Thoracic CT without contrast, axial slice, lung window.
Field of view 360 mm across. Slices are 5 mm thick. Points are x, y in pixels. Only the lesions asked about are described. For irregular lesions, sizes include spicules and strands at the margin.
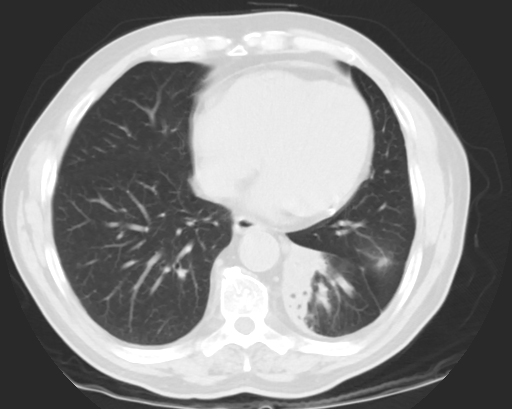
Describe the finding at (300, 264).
Solid mass in the left lung, posterior, about 73 by 51 mm.